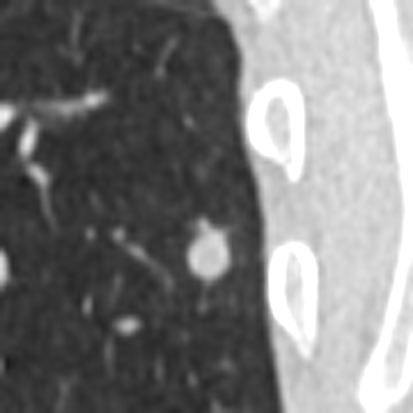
CT of the lungs, enlarged coronal reformat, lung window settings.
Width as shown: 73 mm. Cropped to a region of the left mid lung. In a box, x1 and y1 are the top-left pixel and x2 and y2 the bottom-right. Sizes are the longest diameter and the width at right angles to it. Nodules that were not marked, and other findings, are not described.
{"findings": "Solid nodule in the mid zone of the left lung, about 0.9 x 0.8 cm.", "appearance": "It is of uniform soft-tissue density and hides the vessels within it.", "position": "Its bounding box is x1=191 y1=232 x2=233 y2=282."}